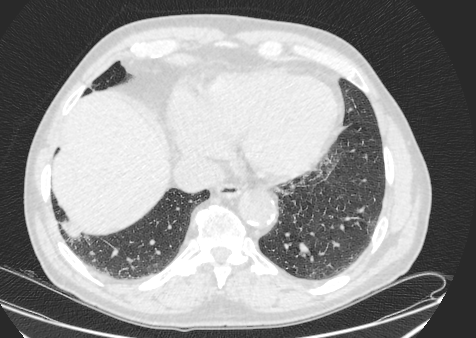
CT of the lungs, axial image, lung window.
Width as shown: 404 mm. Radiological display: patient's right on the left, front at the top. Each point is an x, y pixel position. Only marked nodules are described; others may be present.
Description: A solid nodule is seen in the right lung, posterior; it measures about 2.4 x 1.3 cm on this slice. Location on the image: (74, 235).